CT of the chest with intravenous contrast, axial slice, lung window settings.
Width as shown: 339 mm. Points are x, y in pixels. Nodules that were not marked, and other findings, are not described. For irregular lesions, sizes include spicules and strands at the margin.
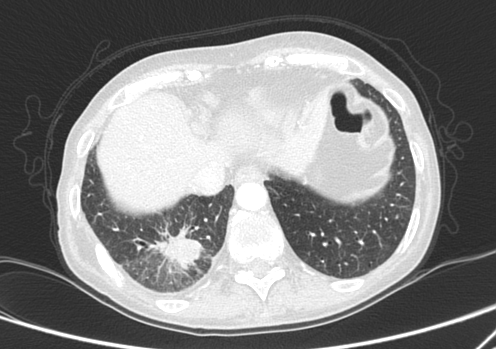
Solid lesion in the right lower lobe, posteriorly, about 3.2 x 2.8 cm. It lies at (184, 250).